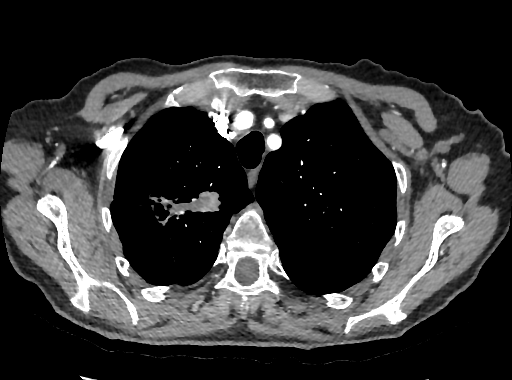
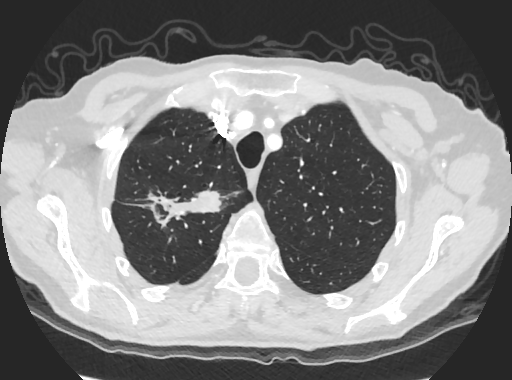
CT of the chest, axial slice, mediastinal window, then lung window.
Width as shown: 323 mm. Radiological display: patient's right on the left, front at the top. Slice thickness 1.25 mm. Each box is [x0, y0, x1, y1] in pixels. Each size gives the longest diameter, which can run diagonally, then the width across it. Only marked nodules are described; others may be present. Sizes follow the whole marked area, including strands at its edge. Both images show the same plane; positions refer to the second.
- Findings: Solid mass in the right upper zone, away from the chest wall, about 45 x 24 mm.
- Appearance: It is of uniform soft-tissue density and hides the vessels within it. It is of soft-tissue attenuation, about 40 HU.
- Position: It lies within [149, 191, 220, 225].
- Impression: Solid mass in the upper zone of the right lung, 45 mm. A lung mass over 3 cm is treated as cancer until proven otherwise and usually needs PET/CT and tissue sampling.